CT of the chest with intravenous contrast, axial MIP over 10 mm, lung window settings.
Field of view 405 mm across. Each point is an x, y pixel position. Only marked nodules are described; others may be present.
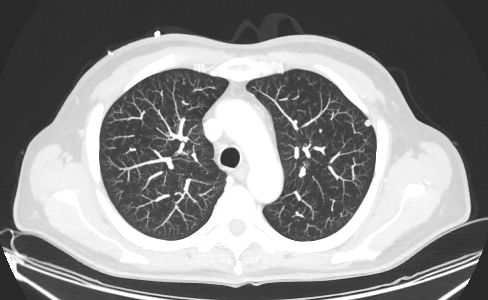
- Findings: This projection shows a solid nodule of about 7 mm in the left upper lobe.
- Position: It lies at (368, 123).
- Impression: Solid nodule in the left upper lobe, mean diameter 7 mm.